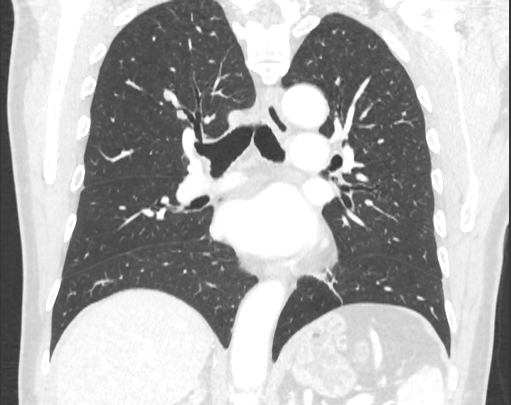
Thoracic CT, contrast-enhanced, coronal reformatted image, lung window.
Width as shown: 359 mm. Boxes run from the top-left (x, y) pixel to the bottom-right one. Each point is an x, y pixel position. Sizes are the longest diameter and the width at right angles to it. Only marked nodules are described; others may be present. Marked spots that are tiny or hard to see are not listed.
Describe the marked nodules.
At least two nodules are seen on this plane. (1) Solid lesion, 0.8 x 0.7 cm, in the right upper lobe, within (164, 91) to (174, 100). (2) 0.4 x 0.3 cm lung nodule in the left upper zone, at (404, 114).